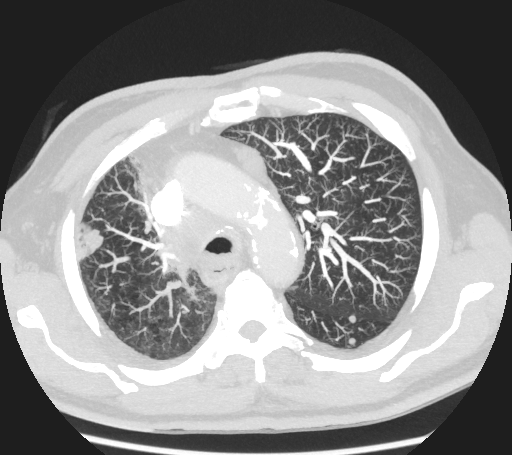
Thoracic CT, axial maximum intensity projection, 10 mm slab, lung window (level -450, width 1500 HU).
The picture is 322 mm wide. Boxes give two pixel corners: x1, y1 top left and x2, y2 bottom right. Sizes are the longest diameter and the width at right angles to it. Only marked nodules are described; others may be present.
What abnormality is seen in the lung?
There is a pulmonary nodule in the left lung, posterior, measuring about 5 mm.
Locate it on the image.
Location on the image: x1=348 y1=316 x2=355 y2=323.